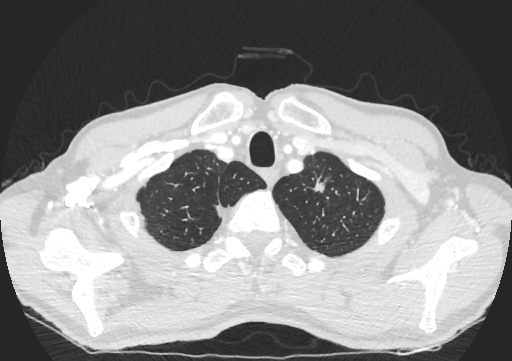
Thoracic CT with intravenous contrast, transverse slice, lung window.
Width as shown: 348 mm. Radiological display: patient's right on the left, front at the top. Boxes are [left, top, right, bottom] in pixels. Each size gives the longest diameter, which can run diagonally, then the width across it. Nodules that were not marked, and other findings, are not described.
This slice shows two pulmonary nodules. (1) Lesion, 10 by 9 mm, in the right upper lobe, within [217, 206, 230, 220]. (2) Solid nodule, 8 by 5 mm, in the left upper lobe, within [314, 183, 323, 190].